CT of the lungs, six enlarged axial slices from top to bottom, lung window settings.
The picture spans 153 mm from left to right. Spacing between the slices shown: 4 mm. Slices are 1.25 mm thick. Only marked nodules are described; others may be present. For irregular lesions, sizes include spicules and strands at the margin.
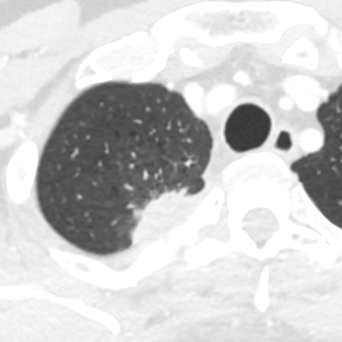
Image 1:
An elongated opacity is seen in the lung; it measures about 48 x 16 mm on this slice.
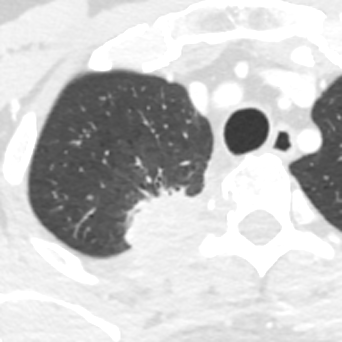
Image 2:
At this level it is about 71 x 35 mm.
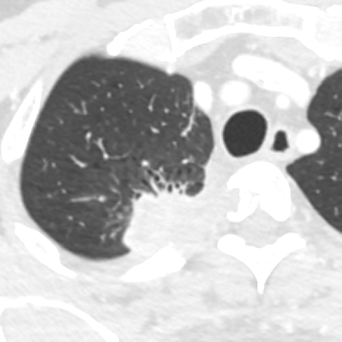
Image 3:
The mass measures about 58 x 38 mm here.
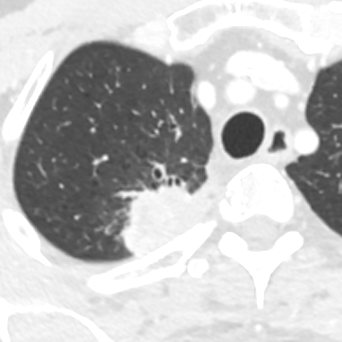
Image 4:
At this level it is about 53 x 30 mm.
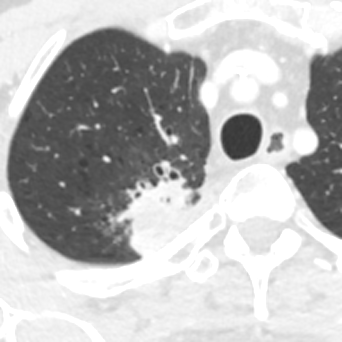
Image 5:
About 44 x 25 mm here.
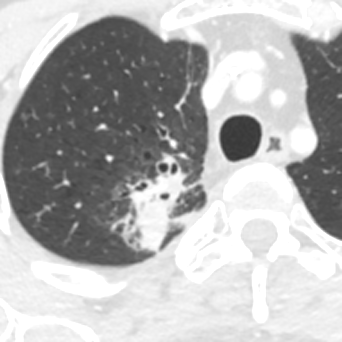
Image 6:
The mass measures about 38 x 21 mm here.
Conclusion: Solid mass in the lung, up to 71 mm on these images.